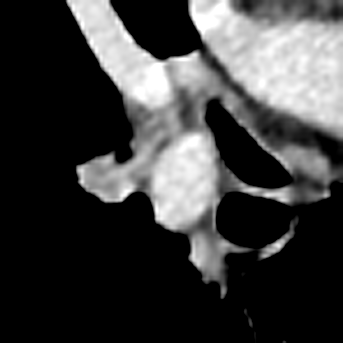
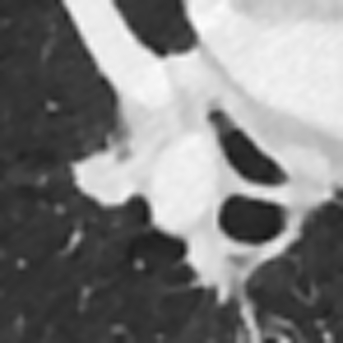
Chest CT, enlarged transverse slice, shown in a soft-tissue window and a lung window.
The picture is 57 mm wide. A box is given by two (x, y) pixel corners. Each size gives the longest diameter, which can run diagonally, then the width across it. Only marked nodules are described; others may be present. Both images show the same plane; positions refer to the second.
Description: This slice shows a solid lesion of about 11 by 8 mm in the lung, abutting the mediastinal or hilar structures. It is dense throughout, with no ground-glass part. Location on the image: (74, 153)-(138, 208).
IMPRESSION: Solid lesion in the lung, 11 mm.